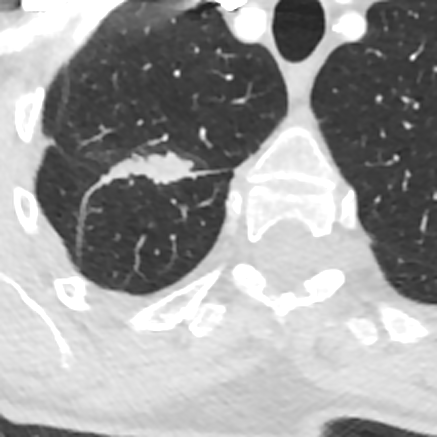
CT of the lungs, enlarged axial slice, lung window.
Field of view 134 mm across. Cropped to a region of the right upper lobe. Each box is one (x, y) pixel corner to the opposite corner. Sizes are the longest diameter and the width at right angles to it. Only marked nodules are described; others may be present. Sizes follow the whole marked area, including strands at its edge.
A solid mass is seen in the right upper lobe; it measures about 31 x 11 mm on this slice. It lies within (98, 152) to (196, 186).